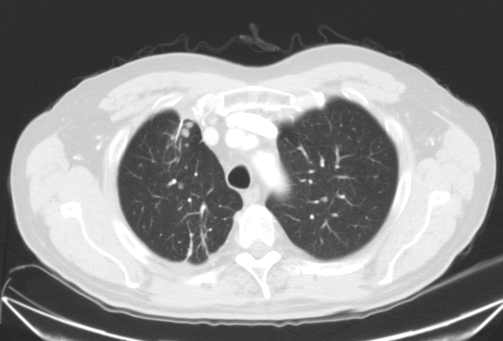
CT of the lungs, contrast-enhanced, axial image, lung window.
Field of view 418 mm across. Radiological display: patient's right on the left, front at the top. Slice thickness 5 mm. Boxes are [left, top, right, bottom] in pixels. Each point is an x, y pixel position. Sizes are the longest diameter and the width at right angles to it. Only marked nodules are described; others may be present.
Description: At least five nodules are seen on this slice. (1) Nodule, 5 mm, in the right lung, away from the chest wall, at (181, 185). (2) Nodule, 4 mm, in the right lung, anterior, surrounded by aerated lung, at (186, 145). (3) Nodule, 3 mm, in the right lung, surrounded by aerated lung, at (186, 167). (4) Cluster of touching nodules or irregular nodule, 13 x 8 mm, in the right lung, anterior, within [182, 122, 192, 137]. (5) Nodule, 7 mm, in the upper zone of the left lung, away from the chest wall, within [321, 196, 328, 202].
Conclusion: Multiple pulmonary nodules in both lungs, up to 13 mm here.